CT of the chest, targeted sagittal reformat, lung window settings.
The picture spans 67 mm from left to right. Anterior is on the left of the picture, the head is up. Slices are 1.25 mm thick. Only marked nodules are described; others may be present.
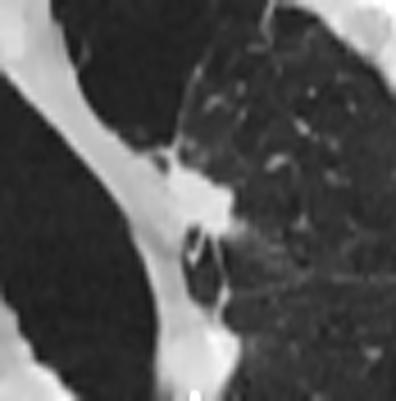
- Findings: There is an oval solid pulmonary nodule, measuring about 14 by 10 mm.
- Appearance: It is dense throughout, with no ground-glass part.
- Impression: Solid pulmonary nodule in the lung, 14 mm.